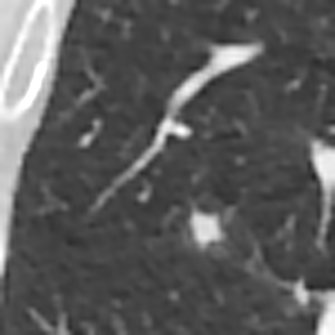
Thoracic CT, targeted axial slice, lung window (level -500, width 1500 HU).
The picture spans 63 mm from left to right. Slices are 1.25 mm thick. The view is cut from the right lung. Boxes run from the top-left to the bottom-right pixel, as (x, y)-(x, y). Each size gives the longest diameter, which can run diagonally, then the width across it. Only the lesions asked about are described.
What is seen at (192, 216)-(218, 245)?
Solid lung nodule in the right lung, surrounded by aerated lung, about 6 mm. It is of uniform soft-tissue density and hides the vessels within it.